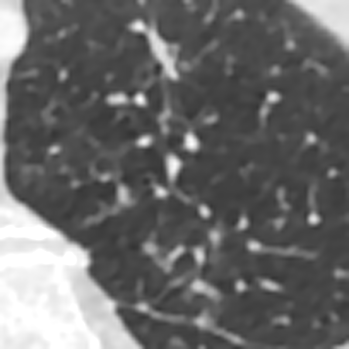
Chest CT, targeted transverse slice, lung window settings.
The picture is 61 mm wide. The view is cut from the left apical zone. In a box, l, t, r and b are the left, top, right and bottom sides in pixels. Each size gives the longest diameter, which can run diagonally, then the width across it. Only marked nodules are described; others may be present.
{"findings": "Nodule in the left apical lung, about 0.4 x 0.3 cm.", "position": "Its bounding box is l=141, t=243, r=160, b=256."}